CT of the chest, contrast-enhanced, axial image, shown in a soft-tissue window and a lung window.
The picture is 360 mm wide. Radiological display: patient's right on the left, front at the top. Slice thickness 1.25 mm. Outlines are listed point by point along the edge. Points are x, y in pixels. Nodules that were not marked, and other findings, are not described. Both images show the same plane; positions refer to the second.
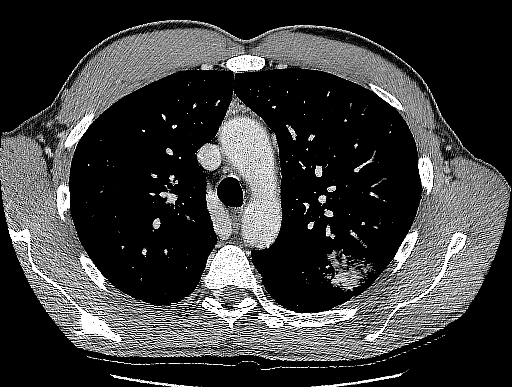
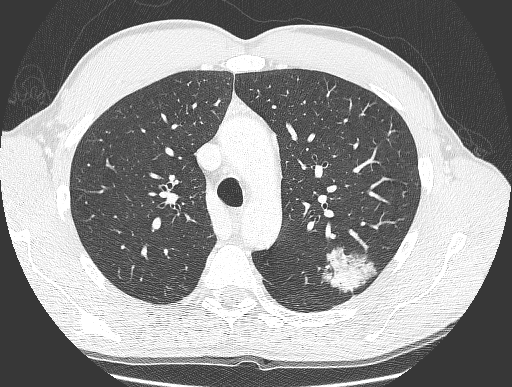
Description: This slice shows a mass of about 4.1 x 3.6 cm in the left upper zone, posteriorly. Outline: 338,244 326,255 320,279 326,288 346,294 359,288 375,276 377,271 369,253 359,250 346,252 342,245.
Conclusion: 4.1 cm mass in the left upper zone.